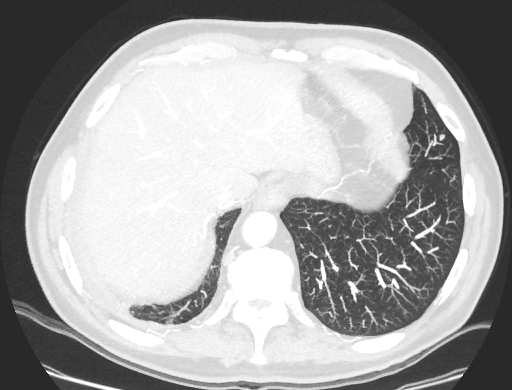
CT of the lungs, axial MIP over 9 mm, lung window (level -550, width 1400 HU).
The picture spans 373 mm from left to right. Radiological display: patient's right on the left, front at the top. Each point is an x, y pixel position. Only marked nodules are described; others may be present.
FINDINGS: This projection shows a nodule of about 0.6 x 0.5 cm in the lower zone of the left lung, anterior. It lies at (442, 136).
Conclusion: Lower zone of the left lung: nodule, mean diameter 0.5 cm.